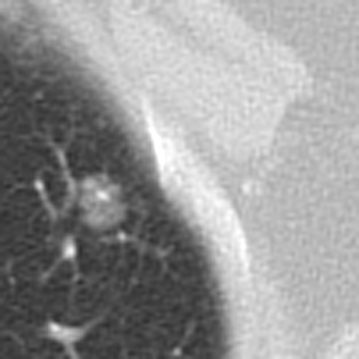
CT of the lungs, enlarged axial image, lung window.
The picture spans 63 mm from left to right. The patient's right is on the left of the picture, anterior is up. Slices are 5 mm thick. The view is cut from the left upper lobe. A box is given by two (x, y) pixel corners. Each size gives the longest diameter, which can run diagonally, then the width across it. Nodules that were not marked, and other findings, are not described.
Description: There is a solid nodule in the left upper lobe, measuring about 1.0 x 0.9 cm. Location on the image: (82, 178)-(131, 230).